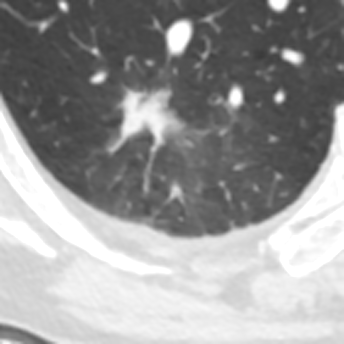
Thoracic CT, series of four enlarged axial images, cranial to caudal, lung window.
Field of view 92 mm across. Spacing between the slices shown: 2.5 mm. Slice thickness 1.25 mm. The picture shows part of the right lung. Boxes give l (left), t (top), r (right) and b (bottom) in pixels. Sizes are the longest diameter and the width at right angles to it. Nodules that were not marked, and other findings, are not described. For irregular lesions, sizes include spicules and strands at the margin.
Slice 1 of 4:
There is a solid pulmonary nodule in the right lung, surrounded by aerated lung, measuring about 1.7 x 1.6 cm. It is dense throughout, with no ground-glass part. It lies within l=121, t=90, r=175, b=143.
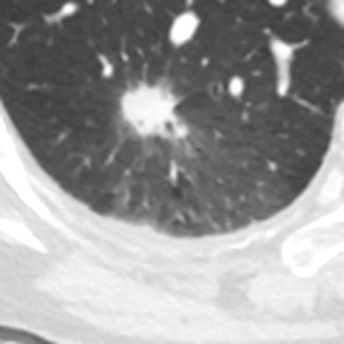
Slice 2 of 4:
A solid pulmonary nodule is seen in the right lung, away from the chest wall; it measures about 2.1 x 1.5 cm on this slice. Its bounding box is l=120, t=83, r=189, b=138.
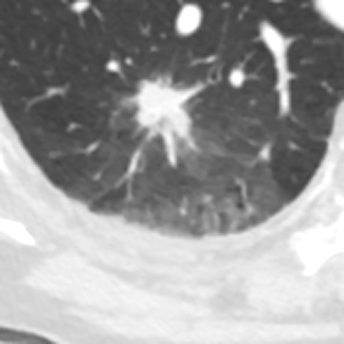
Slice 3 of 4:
A solid pulmonary nodule is seen in the right lung, away from the chest wall; it measures about 2.0 x 1.3 cm on this slice. Its bounding box is l=137, t=78, r=194, b=138.
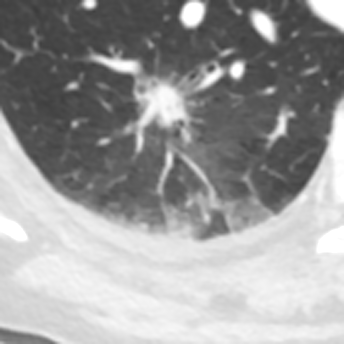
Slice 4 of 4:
Solid pulmonary nodule in the right lung, about 0.8 x 0.7 cm. Location on the image: l=151, t=85, r=180, b=111.
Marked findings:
Solid pulmonary nodule in the right lung, up to 2.1 cm on these images.